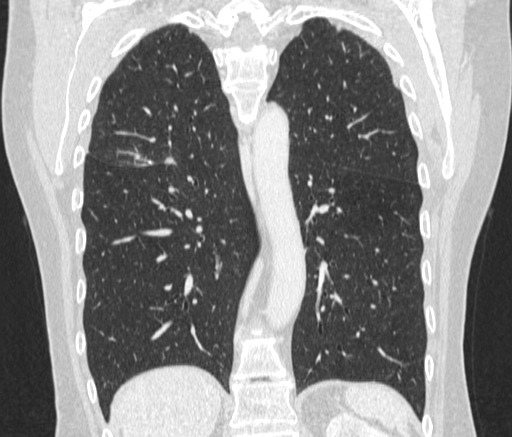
Thoracic CT with intravenous contrast, coronal reformatted image, lung window.
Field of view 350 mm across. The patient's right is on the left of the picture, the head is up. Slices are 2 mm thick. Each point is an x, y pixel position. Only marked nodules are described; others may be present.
Description: A solid pulmonary nodule is seen in the right mid lung; it measures about 8 x 6 mm on this plane. Position: (170, 160).
Conclusion: Solid pulmonary nodule in the mid zone of the right lung, 8 mm.